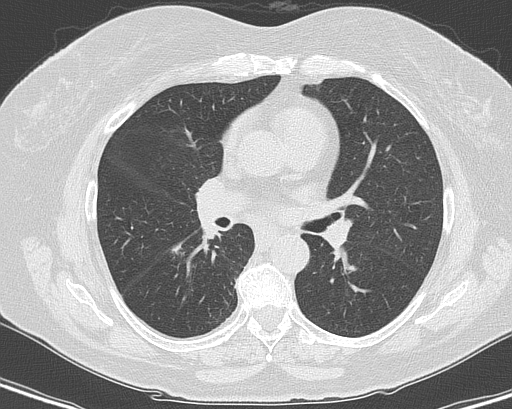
Chest CT, axial image, lung window.
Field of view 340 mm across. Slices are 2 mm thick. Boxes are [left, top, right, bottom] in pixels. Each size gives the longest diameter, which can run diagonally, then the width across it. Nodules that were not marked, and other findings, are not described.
- Findings: There is a solid lung nodule in the right mid lung, measuring about 0.9 x 0.9 cm.
- Position: [172, 243, 184, 255].